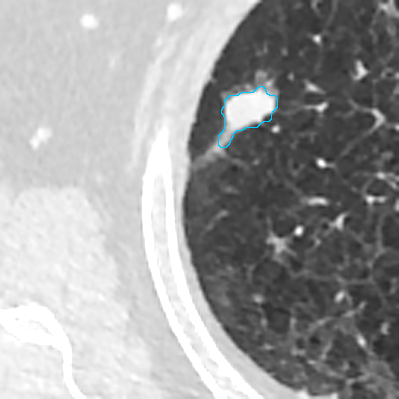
Thoracic CT, enlarged transverse slice, lung window settings.
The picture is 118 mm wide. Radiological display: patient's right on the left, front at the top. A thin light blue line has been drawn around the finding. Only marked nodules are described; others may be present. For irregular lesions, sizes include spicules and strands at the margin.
Findings: This slice shows a lobulated or irregular solid nodule of about 2.1 x 1.2 cm in the lung, subpleural.